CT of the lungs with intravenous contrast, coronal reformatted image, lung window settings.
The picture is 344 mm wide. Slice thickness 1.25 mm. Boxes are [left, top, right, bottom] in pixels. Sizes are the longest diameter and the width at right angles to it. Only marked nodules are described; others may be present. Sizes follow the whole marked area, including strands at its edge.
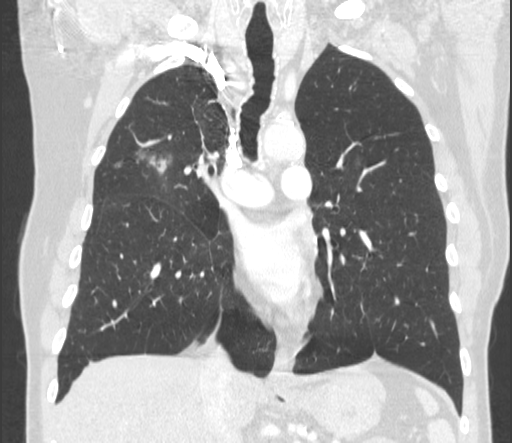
On this image: This plane shows a subsolid nodule of about 24 x 15 mm in the right lung. It lies within [137, 153, 171, 174].